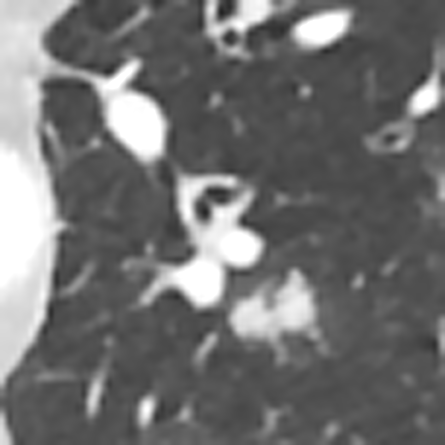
CT of the chest, transverse slice, magnified, lung window settings.
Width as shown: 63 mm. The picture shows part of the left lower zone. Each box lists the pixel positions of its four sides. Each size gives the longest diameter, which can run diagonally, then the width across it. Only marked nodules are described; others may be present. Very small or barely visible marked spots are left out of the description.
- Findings: This slice shows a solid nodule of about 14 by 12 mm in the left lower lung, surrounded by aerated lung.
- Position: left=234, top=266, right=321, bottom=344.
- Impression: Solid nodule in the left lower lung, 14 mm.